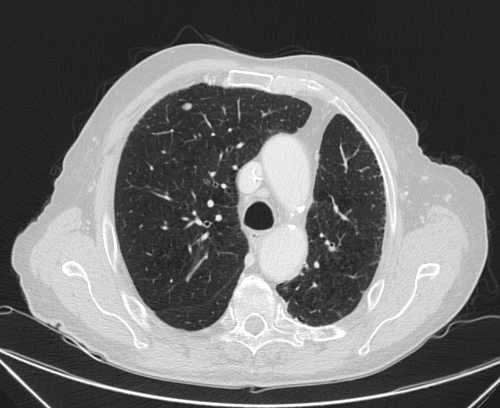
Thoracic CT with intravenous contrast, transverse slice through the upper lungs, lung window settings.
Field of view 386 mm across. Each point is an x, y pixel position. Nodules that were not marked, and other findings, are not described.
Findings: This slice shows a nodule of about 0.9 x 0.6 cm in the right upper lung, anteriorly. It is larger on the slices below. Position: (187, 106).